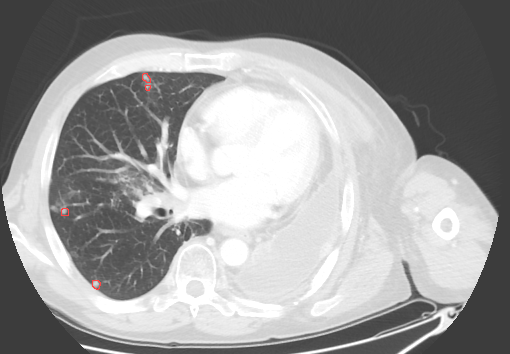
Thoracic CT, transverse slice, lung window settings.
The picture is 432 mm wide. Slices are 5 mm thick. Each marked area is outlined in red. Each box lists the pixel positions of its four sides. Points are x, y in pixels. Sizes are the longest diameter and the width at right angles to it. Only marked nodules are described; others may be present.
On this image: Four nodules are seen on this slice. (1) Nodule, 0.6 x 0.6 cm, in the right lung, close to the pleura, at (64, 212). (2) Nodule, 0.7 x 0.6 cm, in the right lung, posterior, abutting the pleura, within left=93, top=281, right=99, bottom=288. (3) 0.8 x 0.4 cm nodule, anterior, within left=143, top=74, right=149, bottom=81. (4) Nodule, 0.4 x 0.3 cm, anteriorly, at (147, 87).
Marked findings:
Four pulmonary nodules, the largest 0.8 cm on this slice.